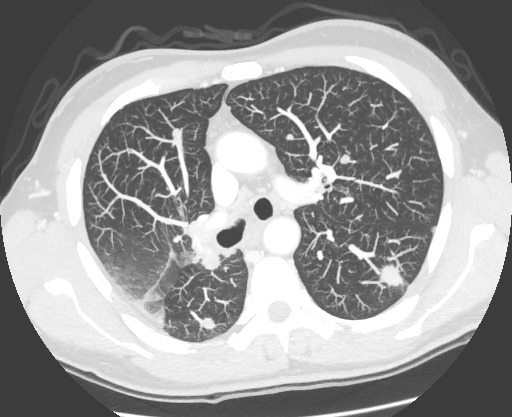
CT of the lungs, 8 mm axial MIP, lung window.
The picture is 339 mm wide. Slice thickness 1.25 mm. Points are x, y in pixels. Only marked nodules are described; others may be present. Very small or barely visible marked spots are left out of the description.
{"findings": "At least four nodules are seen on this projection. (1) 9 mm pulmonary nodule in the right lung, anterior, at (178, 134). (2) Pulmonary nodule, 10 by 10 mm, in the right lung, posteriorly, at (208, 322). (3) 7 mm pulmonary nodule in the left lung, at (345, 160). (4) 19 by 13 mm solid pulmonary nodule in the left lung, posteriorly, at (392, 275)."}